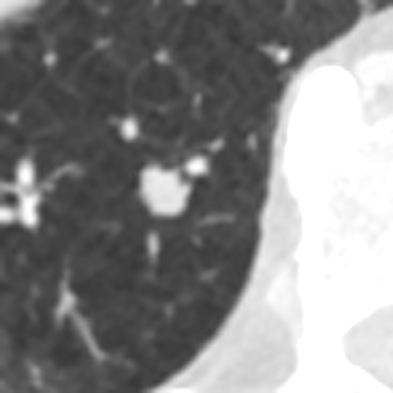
Chest CT, magnified axial slice, lung window.
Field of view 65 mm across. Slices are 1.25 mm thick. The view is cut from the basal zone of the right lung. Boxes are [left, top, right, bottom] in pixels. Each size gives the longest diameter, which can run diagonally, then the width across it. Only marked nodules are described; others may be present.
Description: There is a solid nodule in the right basal zone, away from the chest wall, measuring about 0.7 x 0.6 cm. It is dense throughout, with no ground-glass part. Position: [150, 175, 185, 213].
Summary: 0.7 cm solid nodule in the basal zone of the right lung.